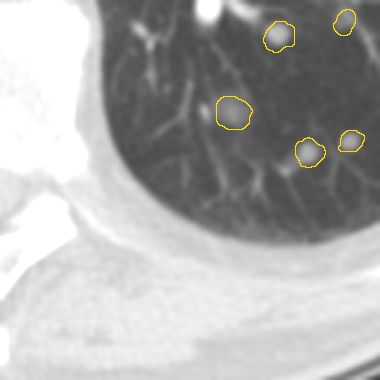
CT of the lungs, enlarged axial image, lung window.
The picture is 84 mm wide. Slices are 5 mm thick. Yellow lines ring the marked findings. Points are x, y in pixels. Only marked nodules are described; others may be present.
{"findings": "This slice shows five pulmonary nodules. (1) 8 mm nodule, at (232, 113). (2) Nodule, 7 mm, surrounded by aerated lung, at (280, 34). (3) Nodule, 6 mm, away from the chest wall, at (309, 153). (4) Nodule, 5 mm, away from the chest wall, at (346, 19). (5) Nodule, 6 by 4 mm, surrounded by aerated lung, at (351, 141).", "impression": "Five pulmonary nodules, the largest 8 mm on this slice."}